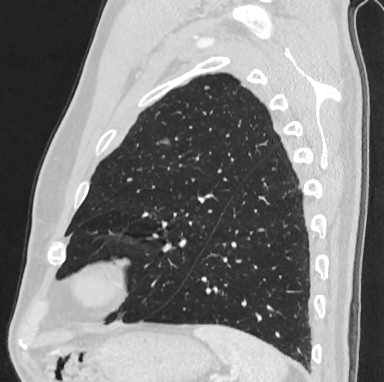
Thoracic CT, sagittal reconstruction, lung window.
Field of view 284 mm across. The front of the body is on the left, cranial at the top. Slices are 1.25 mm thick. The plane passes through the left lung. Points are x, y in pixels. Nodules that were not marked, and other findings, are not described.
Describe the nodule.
There is a nodule in the left upper lobe, measuring about 3 mm.
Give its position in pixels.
It lies at (207, 87).